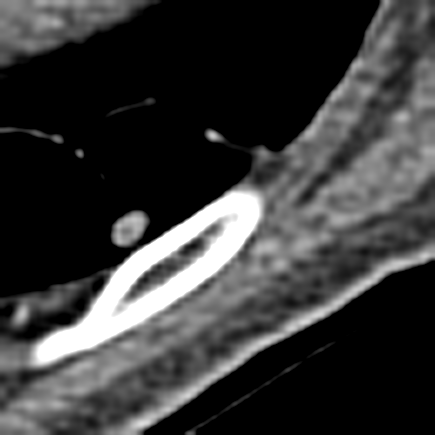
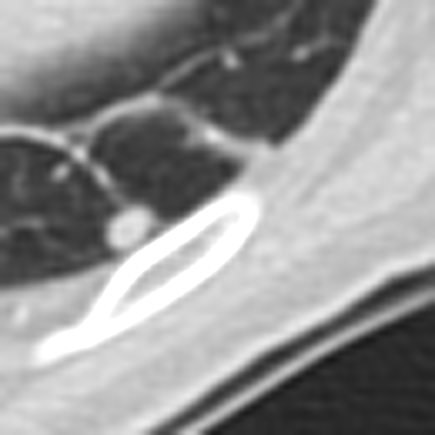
Chest CT, targeted axial image, mediastinal window, then lung window.
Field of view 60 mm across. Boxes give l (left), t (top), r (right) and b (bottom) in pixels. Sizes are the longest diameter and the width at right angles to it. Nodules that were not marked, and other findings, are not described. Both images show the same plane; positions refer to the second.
- Findings: Solid nodule in the lung, in contact with the chest wall pleura, about 7 by 5 mm.
- Position: Its bounding box is l=114, t=208, r=153, b=253.
- Impression: Solid nodule in the lung, 6 mm in average diameter.